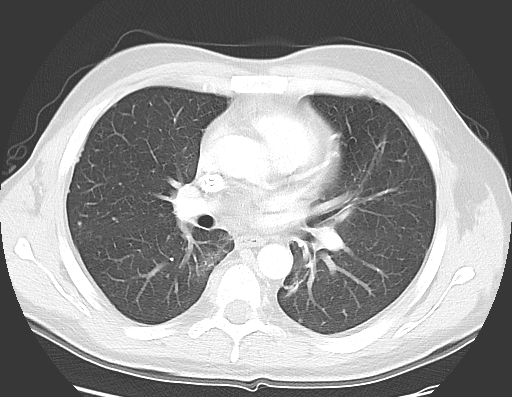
Thoracic CT, contrast-enhanced, transverse slice, lung window.
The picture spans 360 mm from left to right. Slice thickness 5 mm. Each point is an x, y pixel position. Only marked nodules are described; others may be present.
There are two pulmonary nodules on this slice. (1) Nodule, 5 mm, in the mid zone of the right lung, subpleural, at (79, 223). (2) Nodule, 4 mm, in the mid zone of the left lung, posterior, against the mediastinum or hilum, at (301, 320).